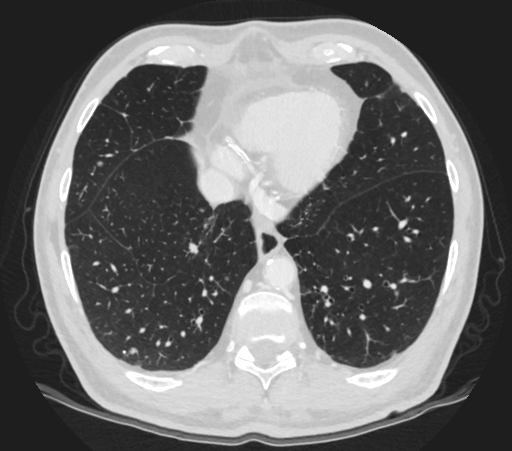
Thoracic CT with intravenous contrast, axial slice, lung window (level -450, width 1500 HU).
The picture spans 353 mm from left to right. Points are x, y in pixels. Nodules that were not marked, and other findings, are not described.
On this image: A nodule is seen in the right basal lung, surrounded by aerated lung; it measures about 6 x 4 mm on this slice. It lies at (193, 247).
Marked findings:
Nodule in the basal zone of the right lung, mean diameter 5 mm.